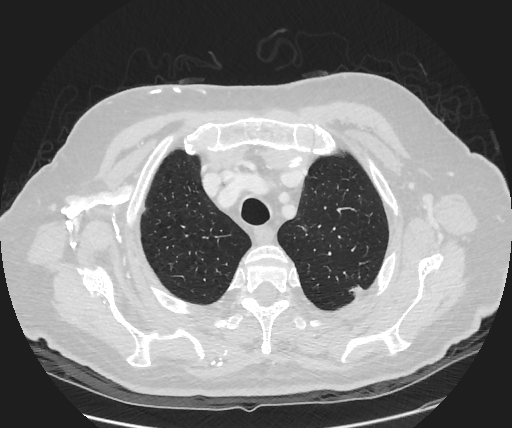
Thoracic CT, contrast-enhanced, axial image through the upper lungs, lung window (level -450, width 1500 HU).
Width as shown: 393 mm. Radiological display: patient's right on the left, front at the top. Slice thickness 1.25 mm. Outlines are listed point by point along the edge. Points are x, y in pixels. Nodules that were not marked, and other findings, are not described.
This slice shows a lung nodule of about 14 x 11 mm in the left upper lung, posterior. It is larger on the slices below. Its outline runs through (358, 284) (348, 291) (352, 293) (355, 298) (363, 293) (365, 290).